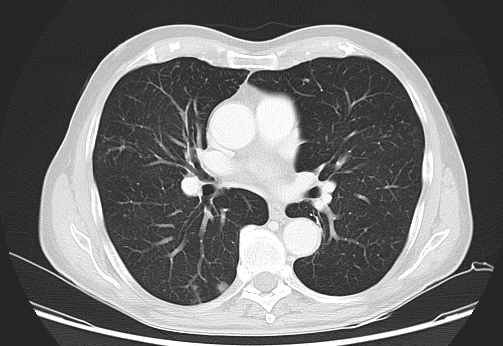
Thoracic CT, axial slice through the mid lungs, lung window (level -500, width 1500 HU).
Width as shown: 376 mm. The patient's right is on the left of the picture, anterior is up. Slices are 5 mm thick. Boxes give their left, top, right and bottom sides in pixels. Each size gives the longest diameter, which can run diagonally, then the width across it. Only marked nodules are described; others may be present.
FINDINGS: There are two pulmonary nodules on this slice. (1) Lung nodule, 6 mm, in the mid zone of the right lung, posterior, within left=192, top=285, right=199, bottom=291. (2) Lung nodule, 10 x 10 mm, in the right mid lung, posteriorly, within left=217, top=281, right=229, bottom=293.
IMPRESSION: Multiple pulmonary nodules in the right lung, up to 10 mm here.